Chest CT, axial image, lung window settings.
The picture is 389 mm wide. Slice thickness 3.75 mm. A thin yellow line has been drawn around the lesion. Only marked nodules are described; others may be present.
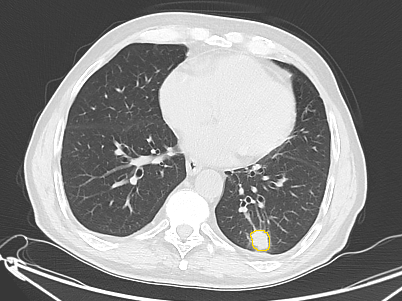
A solid nodule is seen in the lower zone of the left lung, posteriorly; it measures about 21 x 18 mm on this slice.